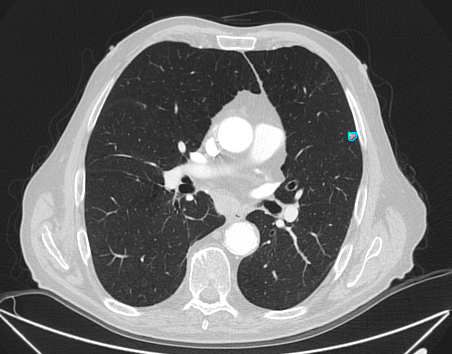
CT of the lungs with intravenous contrast, transverse slice, lung window settings.
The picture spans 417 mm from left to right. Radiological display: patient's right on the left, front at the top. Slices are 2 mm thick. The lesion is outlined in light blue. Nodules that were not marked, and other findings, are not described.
There is a solid nodule in the left mid zone, abutting the pleura, measuring about 7 mm.